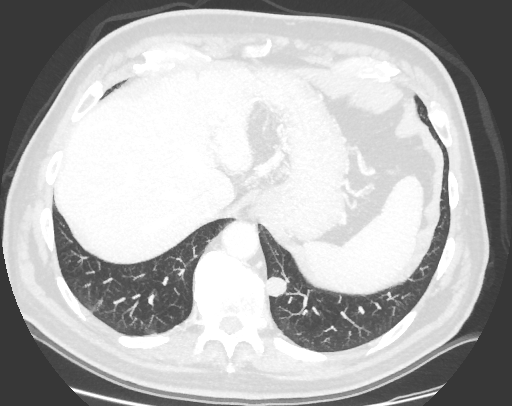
Chest CT, contrast-enhanced, axial MIP over 8 mm, lung window.
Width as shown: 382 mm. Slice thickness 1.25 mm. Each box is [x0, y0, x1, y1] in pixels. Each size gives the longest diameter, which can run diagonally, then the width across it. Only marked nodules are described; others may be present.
Round solid nodule in the left lower lobe, posteriorly, about 1.7 x 1.6 cm. Position: [266, 277, 286, 297].